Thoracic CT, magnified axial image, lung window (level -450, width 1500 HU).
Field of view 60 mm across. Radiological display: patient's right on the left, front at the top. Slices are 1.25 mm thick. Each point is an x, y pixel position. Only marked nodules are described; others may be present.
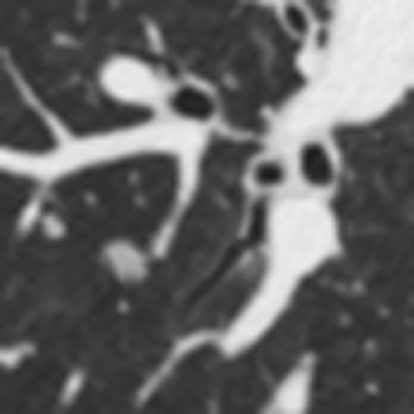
FINDINGS: There are two pulmonary nodules on this slice. (1) Nodule, 4 mm, away from the chest wall, at (57, 230). (2) 5 mm solid nodule, at (125, 263).
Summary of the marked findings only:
Two pulmonary nodules, the largest 5 mm on this slice.